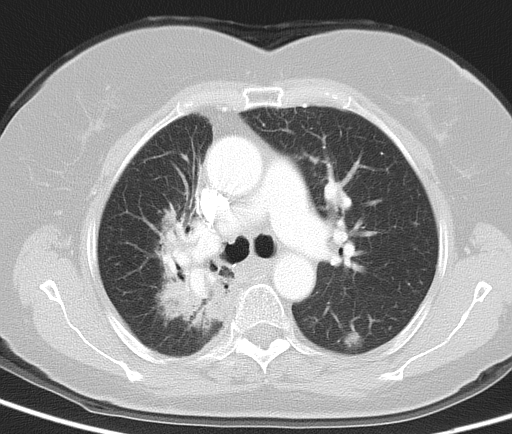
CT of the lungs, contrast-enhanced, axial slice, lung window.
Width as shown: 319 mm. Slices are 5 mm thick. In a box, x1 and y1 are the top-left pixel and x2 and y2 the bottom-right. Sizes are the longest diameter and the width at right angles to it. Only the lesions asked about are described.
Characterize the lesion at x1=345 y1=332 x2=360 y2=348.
Solid nodule in the left lung, posteriorly, about 1.1 x 1.0 cm.